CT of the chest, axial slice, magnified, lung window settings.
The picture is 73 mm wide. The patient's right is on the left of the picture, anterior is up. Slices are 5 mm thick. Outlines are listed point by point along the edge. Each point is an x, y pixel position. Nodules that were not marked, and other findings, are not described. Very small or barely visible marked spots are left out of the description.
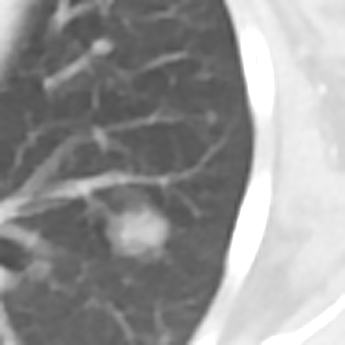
- Findings: This slice shows at least two nodules. (1) 7 mm nodule, away from the chest wall, outline 38,257 30,262 26,277 45,285 60,268 49,257. (2) 14 by 13 mm solid nodule, outline 122,210 110,223 111,248 132,260 159,263 171,244 167,217 159,206.
- Impression: Multiple pulmonary nodules, up to 14 mm here.